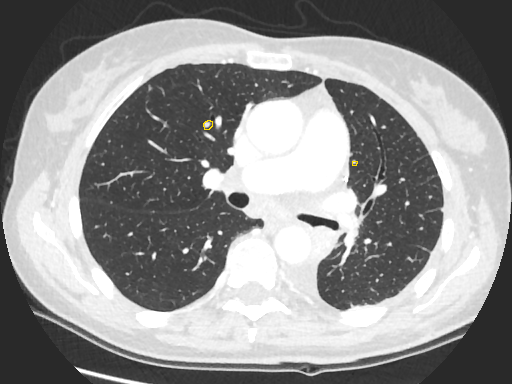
CT of the lungs, contrast-enhanced, transverse slice, lung window (level -550, width 1400 HU).
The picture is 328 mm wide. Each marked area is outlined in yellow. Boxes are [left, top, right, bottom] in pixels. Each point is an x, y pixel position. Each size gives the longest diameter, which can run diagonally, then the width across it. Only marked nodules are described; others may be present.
- Findings: There are two pulmonary nodules on this slice. (1) Pulmonary nodule, 6 by 4 mm, in the right mid lung, anterior, away from the chest wall, within [204, 121, 211, 128]. (2) Pulmonary nodule, 2 mm, in the left mid zone, at (354, 163).
- Impression: Multiple pulmonary nodules in both lungs, up to 6 mm here.